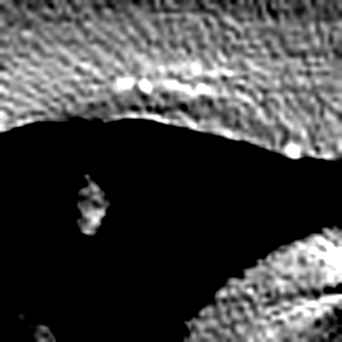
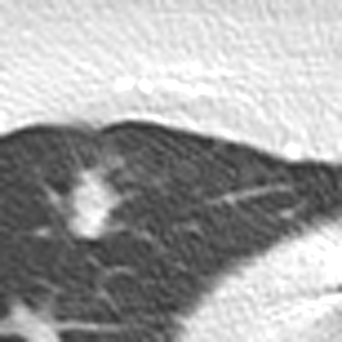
Chest CT, targeted axial image, shown in a soft-tissue window and a lung window.
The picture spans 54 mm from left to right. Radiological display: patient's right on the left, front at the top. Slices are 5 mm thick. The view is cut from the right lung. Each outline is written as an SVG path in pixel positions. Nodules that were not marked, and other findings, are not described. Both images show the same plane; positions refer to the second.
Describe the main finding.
A solid pulmonary nodule is seen in the right lung, peripheral; it measures about 11 x 8 mm on this slice.
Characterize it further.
It lies about 7 mm from the chest wall pleura.
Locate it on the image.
Outline: M87 169L76 184L71 227L83 239H102L119 209V189L109 174Z.